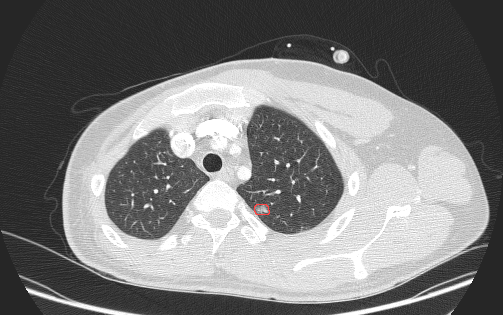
Chest CT, transverse slice, lung window settings.
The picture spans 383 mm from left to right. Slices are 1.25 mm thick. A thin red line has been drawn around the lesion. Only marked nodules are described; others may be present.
Subsolid nodule in the left upper zone, posteriorly, about 11 by 8 mm.